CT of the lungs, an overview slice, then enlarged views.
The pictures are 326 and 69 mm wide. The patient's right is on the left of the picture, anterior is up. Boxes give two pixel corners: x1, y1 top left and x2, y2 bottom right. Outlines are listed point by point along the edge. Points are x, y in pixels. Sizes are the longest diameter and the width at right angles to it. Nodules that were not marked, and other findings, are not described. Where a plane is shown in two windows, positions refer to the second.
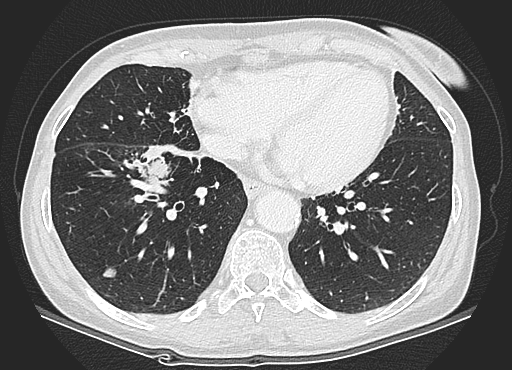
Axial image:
This slice shows two pulmonary nodules. (1) 9 x 6 mm solid nodule in the lower zone of the right lung, posterior, within x1=104 y1=269 x2=116 y2=277. (2) Solid nodule, 19 x 13 mm, in the right lung, outline 161,160 155,160 150,164 148,181 154,188 159,187 160,179 168,175 167,166.
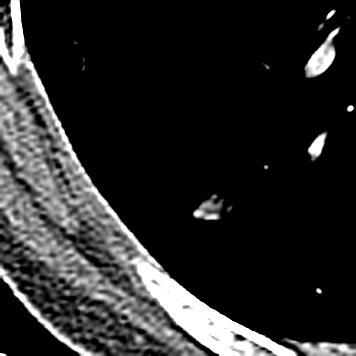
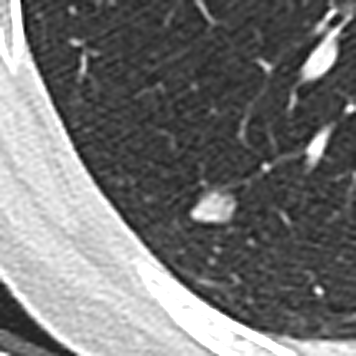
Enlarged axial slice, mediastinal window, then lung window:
Solid nodule in the lung, about 9 x 6 mm. It is dense throughout, with no ground-glass part. Its edge follows 195,212 197,220 219,223 233,218 236,202 212,195.
Summary: These slices show multiple nodules in the right lung.